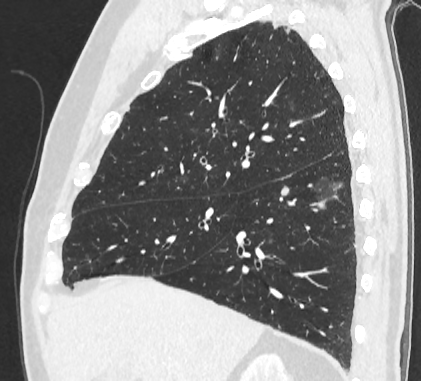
Chest CT, contrast-enhanced, sagittal reformatted image, lung window (level -550, width 1400 HU).
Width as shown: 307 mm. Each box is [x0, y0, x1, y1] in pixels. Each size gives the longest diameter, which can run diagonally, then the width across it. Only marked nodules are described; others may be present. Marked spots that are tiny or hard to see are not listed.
Description: At least two nodules are seen on this plane. (1) Solid nodule, 7 mm, in the mid lung, posteriorly, within [281, 187, 289, 195]. (2) 6 mm nodule in the mid zone, posterior, within [320, 201, 326, 208].
IMPRESSION: Multiple pulmonary nodules, up to 7 mm here.